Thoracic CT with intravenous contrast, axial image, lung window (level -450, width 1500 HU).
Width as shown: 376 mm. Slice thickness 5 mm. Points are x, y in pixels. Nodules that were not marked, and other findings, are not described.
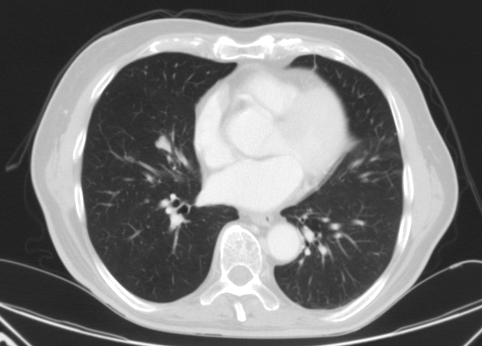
This slice shows two pulmonary nodules. (1) Lung nodule, 4 mm, in the right lung, at (147, 201). (2) 16 by 11 mm solid lung nodule in the right lung, surrounded by aerated lung, at (163, 143).